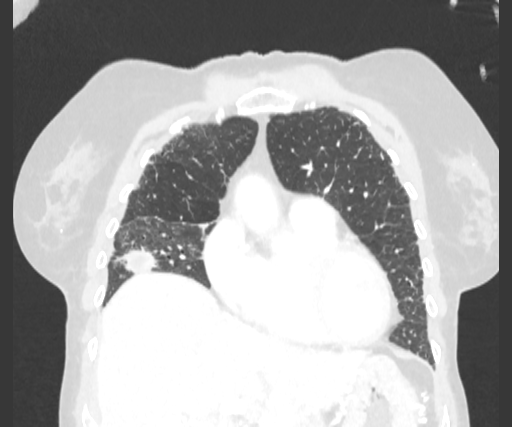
Chest CT, contrast-enhanced, coronal reformatted image, lung window.
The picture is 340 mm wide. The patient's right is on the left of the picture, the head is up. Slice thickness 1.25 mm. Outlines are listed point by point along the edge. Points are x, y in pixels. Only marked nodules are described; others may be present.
This plane shows a solid pulmonary nodule of about 2.2 x 1.8 cm in the right lower zone. It is dense throughout, with no ground-glass part. Its edge follows 143,248 140,252 139,250 132,250 123,256 127,260 126,268 137,274 141,274 143,270 150,270 150,267 154,266 152,256 149,252 145,252.